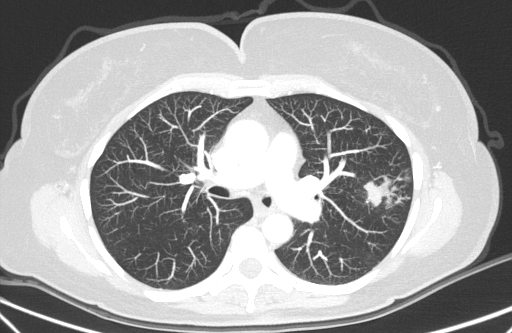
CT of the lungs, 10 mm axial MIP, lung window (level -550, width 1400 HU).
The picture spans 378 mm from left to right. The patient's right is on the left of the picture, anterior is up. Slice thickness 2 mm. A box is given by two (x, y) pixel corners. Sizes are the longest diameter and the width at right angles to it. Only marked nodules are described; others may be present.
Description: Solid nodule in the left mid lung, about 21 x 20 mm. It lies within (364, 181)-(388, 207).
IMPRESSION: 21 mm solid nodule in the mid zone of the left lung.